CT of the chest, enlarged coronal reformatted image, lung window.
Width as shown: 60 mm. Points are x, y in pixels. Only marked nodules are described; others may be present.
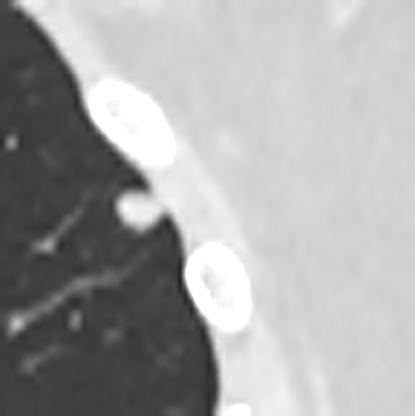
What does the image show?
A solid nodule is seen in the lung; it measures about 0.7 x 0.6 cm on this plane.
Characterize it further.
It is of uniform soft-tissue density and hides the vessels within it.
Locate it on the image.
Location on the image: (141, 210).